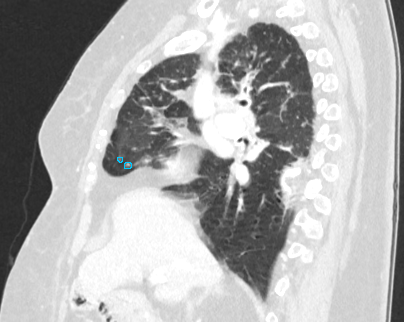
Thoracic CT, sagittal reformatted image, lung window settings.
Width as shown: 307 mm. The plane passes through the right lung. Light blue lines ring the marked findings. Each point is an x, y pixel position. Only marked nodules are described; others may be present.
- Findings: Two nodules are seen on this plane. (1) 3 mm lung nodule in the right lung, anteriorly, at (120, 159). (2) 5 mm lung nodule in the right lung, anterior, at (127, 165).
- Impression: Multiple pulmonary nodules, up to 5 mm here.